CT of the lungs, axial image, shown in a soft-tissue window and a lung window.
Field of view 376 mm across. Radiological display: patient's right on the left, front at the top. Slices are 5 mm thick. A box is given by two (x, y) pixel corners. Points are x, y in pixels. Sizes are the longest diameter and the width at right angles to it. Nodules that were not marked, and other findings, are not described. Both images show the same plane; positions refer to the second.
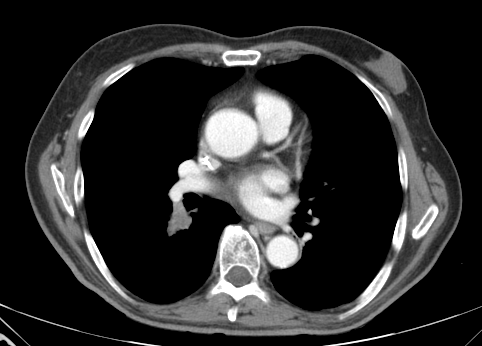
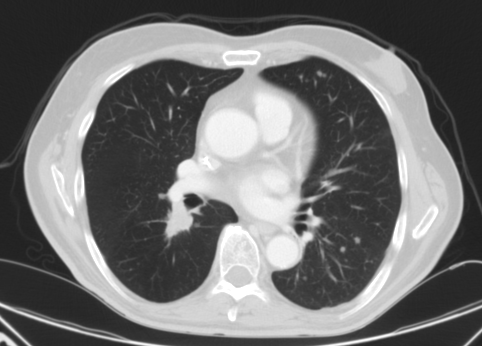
- Findings: At least seven lesions are seen on this slice. (1) 0.6 x 0.5 cm nodule in the right mid lung, against the mediastinum or hilum, within (159, 194)-(166, 199). (2) Solid mass, 3.4 x 2.2 cm, in the mid zone of the right lung, within (165, 202)-(192, 241). (3) 0.3 x 0.3 cm nodule in the mid zone of the left lung, anteriorly, at (300, 76). (4) Nodule, 0.5 x 0.4 cm, in the left mid zone, posteriorly, away from the chest wall, at (305, 278). (5) Cluster of touching nodules or irregular nodule, 1.0 x 0.5 cm, in the left mid zone, anterior, peripheral, within (315, 70)-(326, 78). (6) 0.5 x 0.4 cm nodule in the left mid lung, posteriorly, away from the chest wall, at (343, 249). (7) 0.6 x 0.5 cm nodule in the left mid lung, posteriorly, surrounded by aerated lung, within (354, 238)-(360, 243).
- Impression: Multiple pulmonary lesions in both lungs, up to 3.4 cm here.